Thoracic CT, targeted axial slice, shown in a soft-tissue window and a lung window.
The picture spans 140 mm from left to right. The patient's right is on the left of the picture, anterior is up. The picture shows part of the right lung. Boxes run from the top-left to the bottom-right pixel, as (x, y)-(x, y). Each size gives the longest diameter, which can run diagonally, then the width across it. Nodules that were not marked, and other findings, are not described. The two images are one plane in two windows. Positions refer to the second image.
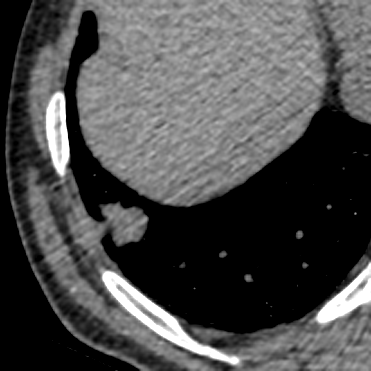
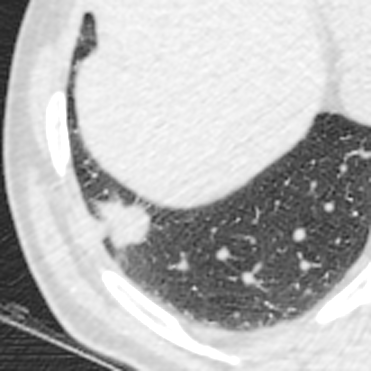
- Findings: A solid nodule is seen in the right lung; it measures about 2.8 x 2.2 cm on this slice.
- Appearance: It is dense throughout, with no ground-glass part.
- Position: (90, 191)-(152, 264).
- Impression: Solid nodule in the right lung, 2.8 cm.